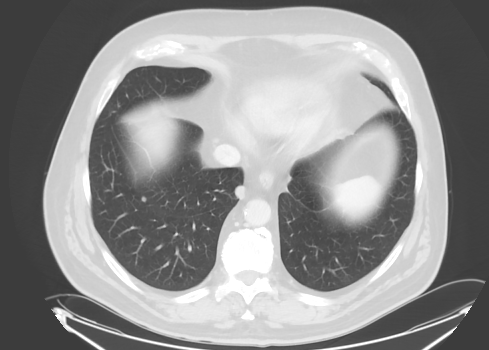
CT of the chest, contrast-enhanced, an overview slice, then enlarged views.
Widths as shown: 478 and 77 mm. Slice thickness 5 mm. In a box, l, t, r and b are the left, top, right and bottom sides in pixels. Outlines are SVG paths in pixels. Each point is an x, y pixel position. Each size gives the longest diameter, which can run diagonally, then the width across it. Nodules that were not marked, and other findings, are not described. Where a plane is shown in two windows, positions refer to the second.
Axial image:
There are two pulmonary nodules on this slice. (1) Nodule, 0.6 x 0.4 cm, in the right basal lung, away from the chest wall, at (144, 199). (2) 1.5 x 0.9 cm solid nodule, within l=235, t=185, r=244, b=199.
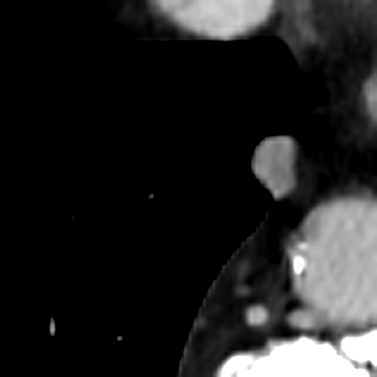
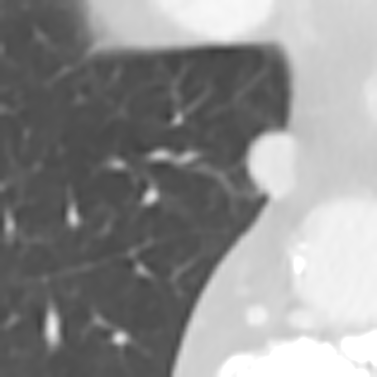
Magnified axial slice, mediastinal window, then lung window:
There is an ovoid solid nodule in the lung, measuring about 1.5 x 0.9 cm. It is dense throughout, with no ground-glass part. Its outline runs through M287 129L265 134L248 161L254 184L269 199L280 193L295 163V137Z.
Conclusion: These slices show multiple nodules.